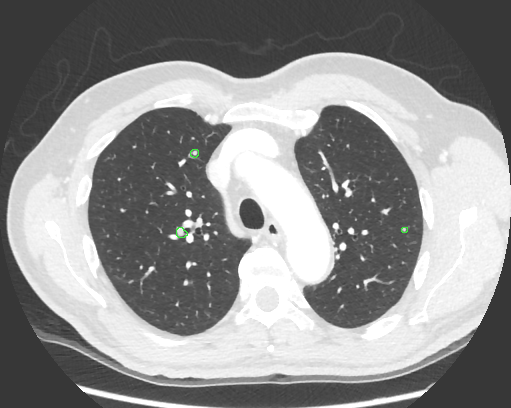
CT of the chest with intravenous contrast, transverse slice, lung window settings.
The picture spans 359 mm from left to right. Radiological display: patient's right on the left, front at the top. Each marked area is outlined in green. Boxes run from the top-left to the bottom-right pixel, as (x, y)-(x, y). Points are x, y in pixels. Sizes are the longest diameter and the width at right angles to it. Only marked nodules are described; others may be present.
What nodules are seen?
This slice shows three pulmonary nodules. (1) 0.7 x 0.6 cm solid lesion in the right upper lobe, surrounded by aerated lung, within (177, 228)-(186, 236). (2) Nodule, 0.5 x 0.5 cm, in the right upper lobe, anterior, surrounded by aerated lung, within (191, 150)-(197, 156). (3) 0.4 x 0.3 cm nodule in the left upper lung, at (404, 229).